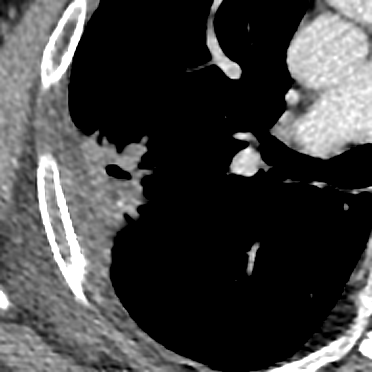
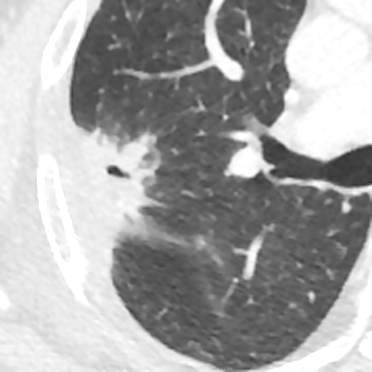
CT of the lungs, magnified axial image, shown in a soft-tissue window and a lung window.
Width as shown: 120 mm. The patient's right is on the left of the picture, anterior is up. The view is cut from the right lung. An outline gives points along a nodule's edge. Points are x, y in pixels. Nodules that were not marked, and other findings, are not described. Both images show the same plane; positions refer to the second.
Findings: There is a solid mass in the right lung, against the costal pleura, measuring about 5.0 x 2.9 cm. It contains a lucency, either an air bronchogram or cavitation. Its edge follows 77,123 73,142 79,196 94,249 109,275 117,246 152,235 147,215 157,205 147,190 160,163 158,139 151,132 122,136 107,127 86,130.
Summary: Right lung: solid mass, 5.0 cm.